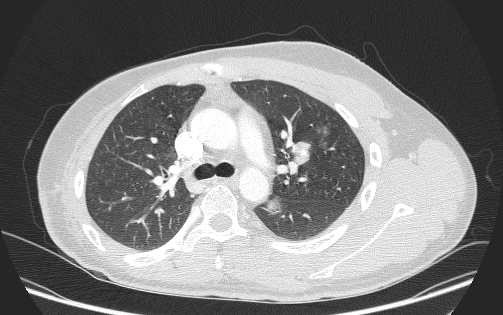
Thoracic CT, contrast-enhanced, axial slice, lung window.
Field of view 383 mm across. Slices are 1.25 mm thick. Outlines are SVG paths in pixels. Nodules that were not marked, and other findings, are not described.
FINDINGS: A solid nodule is seen in the left lung; it measures about 1.7 x 1.6 cm on this slice. It is dense throughout, with no ground-glass part. Its outline runs through M298 143L292 148L294 154L297 155L296 161L300 163H306L308 161V150L310 145L307 143Z.